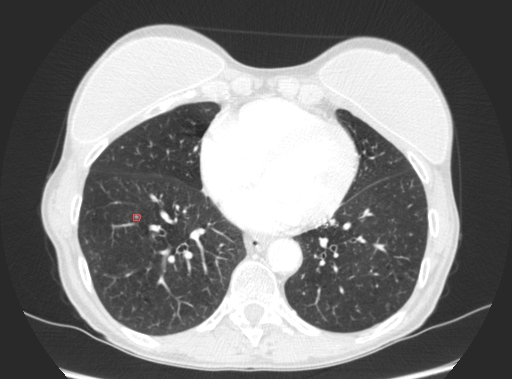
CT of the chest with intravenous contrast, axial slice, lung window settings.
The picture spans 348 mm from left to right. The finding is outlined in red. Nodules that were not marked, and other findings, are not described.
{"findings": "Pulmonary nodule in the lower zone of the right lung, surrounded by aerated lung, about 4 mm."}